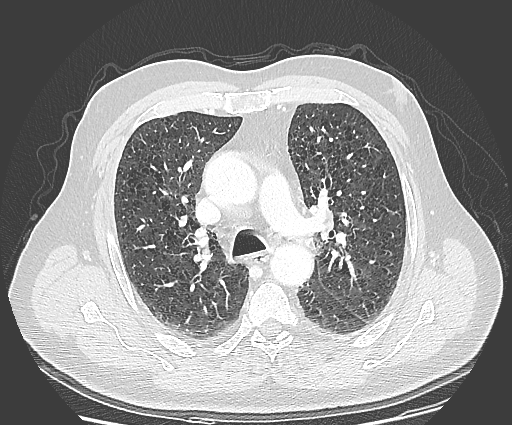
CT of the lungs, series of four axial images, cranial to caudal, lung window settings.
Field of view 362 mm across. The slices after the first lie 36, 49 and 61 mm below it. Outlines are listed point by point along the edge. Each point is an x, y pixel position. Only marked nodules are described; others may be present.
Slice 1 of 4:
No nodule is marked on this slice.
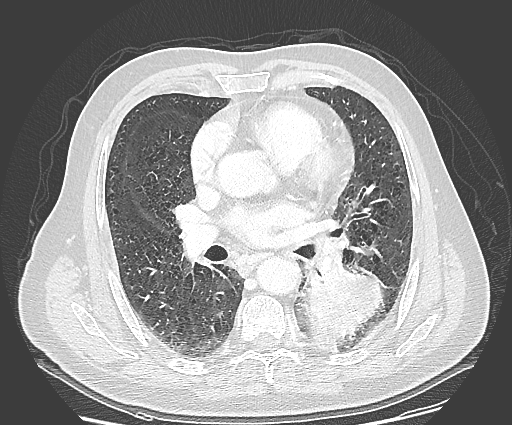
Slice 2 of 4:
Solid mass in the left lung, posterior, about 62 x 48 mm. Its edge follows 376,276 353,273 344,275 338,271 323,283 313,280 312,287 310,286 304,299 312,335 323,343 339,343 352,336 357,324 374,312 382,301.
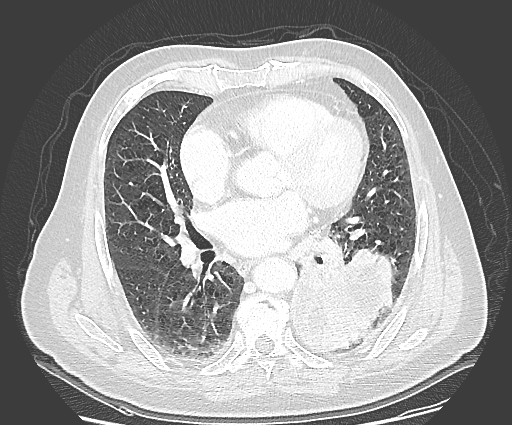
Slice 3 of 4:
It measures about 82 x 68 mm on this slice. Its outline runs through 385,259 362,250 340,268 302,267 292,296 292,320 308,346 324,351 362,343 372,327 373,317 385,306 391,306 390,268.
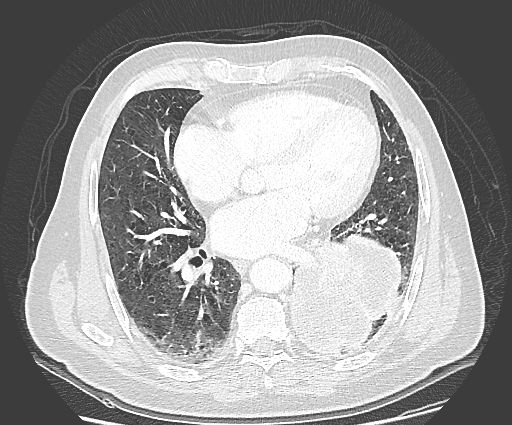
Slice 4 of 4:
The mass measures about 90 x 72 mm here. It is dense throughout, with no ground-glass part. Outline: 373,240 352,239 344,245 328,246 296,269 290,302 292,326 310,348 327,354 358,348 368,338 368,325 394,304 399,291 398,262 393,253.
Impression: Solid mass in the left lung, up to 90 mm on these images.